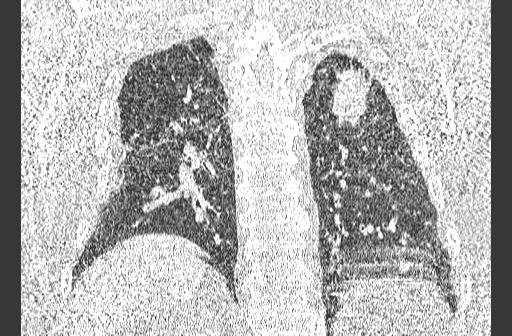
Chest CT, coronal reconstruction, lung window (level -600, width 1500 HU).
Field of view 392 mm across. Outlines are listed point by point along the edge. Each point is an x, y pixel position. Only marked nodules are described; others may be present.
Description: There is a solid mass in the left upper lung, measuring about 4.5 x 3.7 cm. It is of uniform soft-tissue density and hides the vessels within it. Its edge follows (335, 70) (336, 87) (334, 106) (331, 111) (338, 120) (346, 120) (353, 125) (358, 123) (359, 117) (366, 108) (366, 95) (372, 82) (370, 78) (362, 74) (361, 70).
Impression: Solid mass in the left upper zone, 4.5 cm.